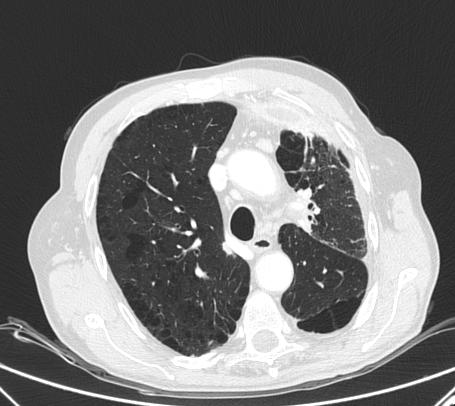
Thoracic CT, six axial slices from top to bottom, lung window.
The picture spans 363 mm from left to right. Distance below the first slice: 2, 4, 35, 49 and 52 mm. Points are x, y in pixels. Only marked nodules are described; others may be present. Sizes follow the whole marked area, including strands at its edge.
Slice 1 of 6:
There is an irregular nodule or cluster of touching nodules in the lung, measuring about 1.5 x 0.6 cm. Location on the image: (227, 250).
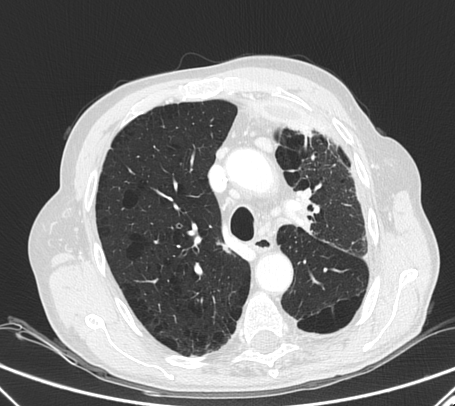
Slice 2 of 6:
Cluster of touching nodules or irregular nodule in the lung, about 1.4 x 0.5 cm. It lies at (225, 248).
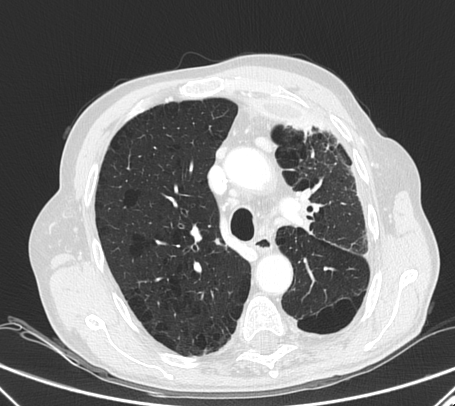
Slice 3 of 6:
There is a nodule in the lung, measuring about 0.5 x 0.5 cm. This slice passes near its lower edge. Location on the image: (217, 241).
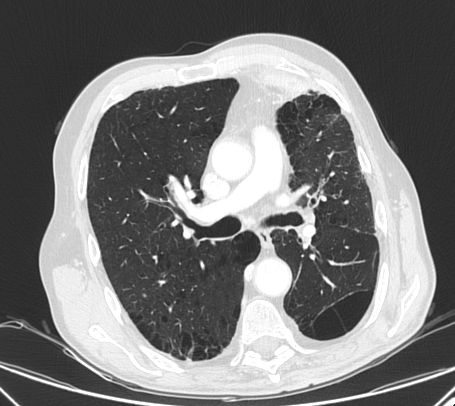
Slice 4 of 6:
This slice shows a nodule of about 0.5 x 0.4 cm in the right mid lung, posterior, away from the chest wall. Location on the image: (145, 296).
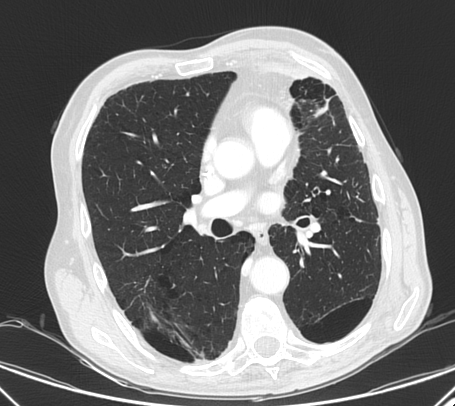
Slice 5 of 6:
A nodule is seen in the right mid zone, posteriorly; it measures about 0.5 x 0.5 cm on this slice. Location on the image: (202, 354).
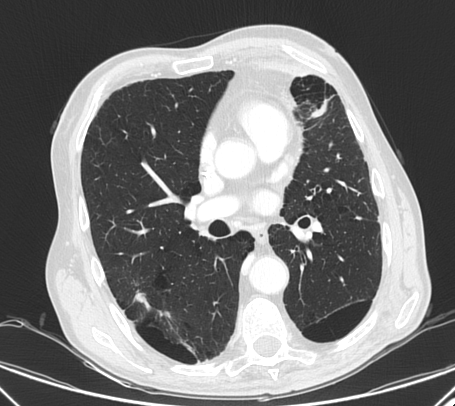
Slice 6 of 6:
This slice shows two pulmonary nodules. (1) Solid nodule, 1.5 x 0.7 cm, in the mid zone of the right lung, posteriorly, at (140, 298). (2) 1.1 x 0.5 cm solid nodule in the mid zone of the right lung, posterior, at (166, 314).
IMPRESSION: These slices show multiple nodules.